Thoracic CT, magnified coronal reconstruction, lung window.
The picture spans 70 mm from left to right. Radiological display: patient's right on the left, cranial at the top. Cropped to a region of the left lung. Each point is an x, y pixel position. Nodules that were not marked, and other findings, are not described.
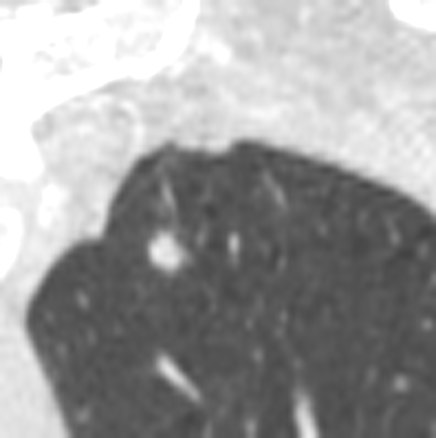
A nodule is seen in the left lung; it measures about 6 mm on this plane. Location on the image: (166, 252).